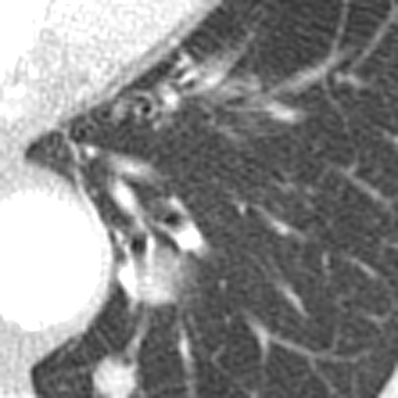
CT of the chest, axial image, magnified, lung window (level -550, width 1400 HU).
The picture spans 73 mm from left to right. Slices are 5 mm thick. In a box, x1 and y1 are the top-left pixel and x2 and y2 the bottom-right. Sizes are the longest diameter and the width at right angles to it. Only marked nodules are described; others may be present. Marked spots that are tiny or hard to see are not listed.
There is a solid nodule in the lung, measuring about 11 x 9 mm. It lies within x1=136 y1=255 x2=182 y2=307.